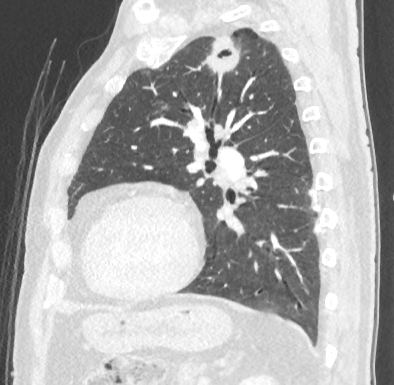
CT of the chest, contrast-enhanced, sagittal reconstruction, lung window settings.
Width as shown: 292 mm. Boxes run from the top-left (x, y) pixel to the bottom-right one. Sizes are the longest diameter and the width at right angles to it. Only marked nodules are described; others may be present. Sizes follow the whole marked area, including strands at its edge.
FINDINGS: Solid mass in the upper lobe, about 37 by 31 mm. Its bounding box is (206, 28) to (239, 73).
IMPRESSION: Solid mass in the upper lobe, 37 mm.